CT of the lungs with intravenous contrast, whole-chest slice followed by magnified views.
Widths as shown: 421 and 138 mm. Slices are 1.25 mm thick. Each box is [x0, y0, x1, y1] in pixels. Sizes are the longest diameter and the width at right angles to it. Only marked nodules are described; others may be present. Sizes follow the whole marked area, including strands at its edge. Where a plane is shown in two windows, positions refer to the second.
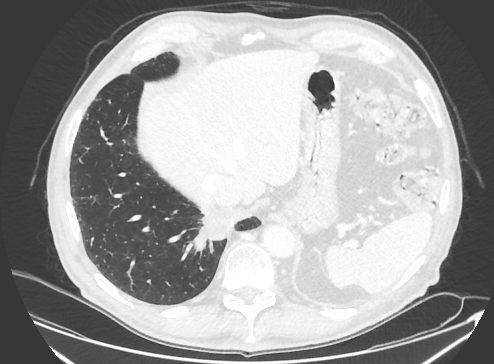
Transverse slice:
There is a solid mass in the lung, measuring about 56 by 34 mm. Location on the image: [193, 208, 250, 252].
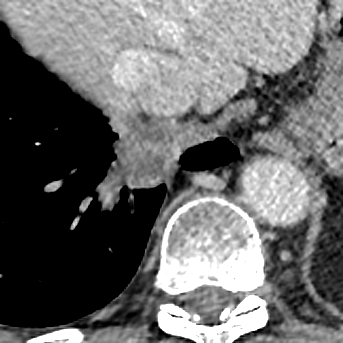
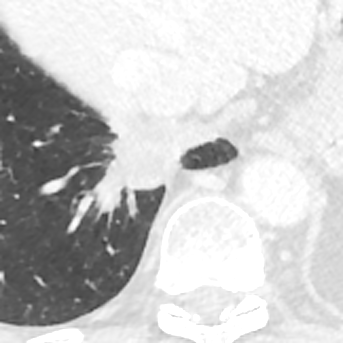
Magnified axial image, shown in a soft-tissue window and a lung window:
An irregularly shaped solid mass is seen in the lung; it measures about 56 by 34 mm on this slice. On the soft-tissue window it remains visible, about 30 HU. Location on the image: [94, 121, 215, 214].
Impression: Solid mass in the lung, up to 56 mm on these images.